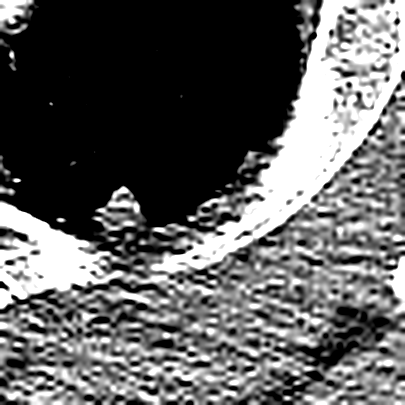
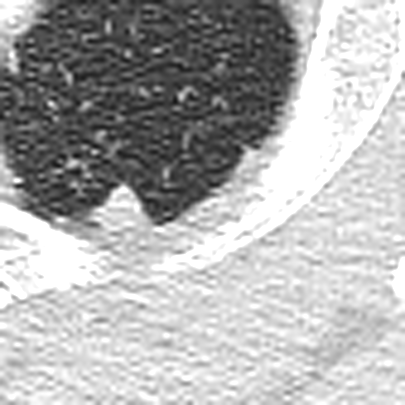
Thoracic CT, axial slice, magnified, shown in a soft-tissue window and a lung window.
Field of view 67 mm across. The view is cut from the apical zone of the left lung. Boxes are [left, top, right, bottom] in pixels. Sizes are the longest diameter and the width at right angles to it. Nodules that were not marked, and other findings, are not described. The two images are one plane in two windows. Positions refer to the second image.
A solid lesion is seen in the left apical lung, against the costal pleura; it measures about 11 by 7 mm on this slice. It is of uniform soft-tissue density and hides the vessels within it. Its bounding box is [93, 193, 156, 235].